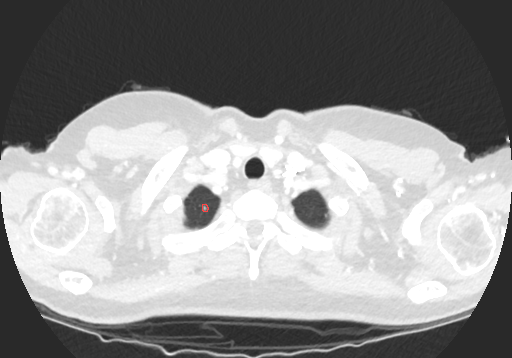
Thoracic CT, transverse slice, lung window settings.
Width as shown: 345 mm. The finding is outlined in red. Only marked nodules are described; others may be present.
On this image: Nodule in the right upper zone, about 4 mm.